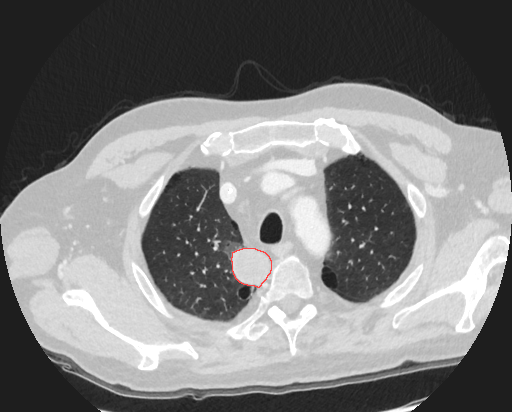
Chest CT, axial image, lung window settings.
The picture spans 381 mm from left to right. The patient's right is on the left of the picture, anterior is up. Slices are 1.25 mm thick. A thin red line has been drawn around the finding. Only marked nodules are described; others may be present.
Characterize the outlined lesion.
This slice shows a rounded solid lung mass of about 3.1 x 2.8 cm in the right upper lobe, against the mediastinum or hilum.
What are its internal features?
It is of uniform soft-tissue density and hides the vessels within it.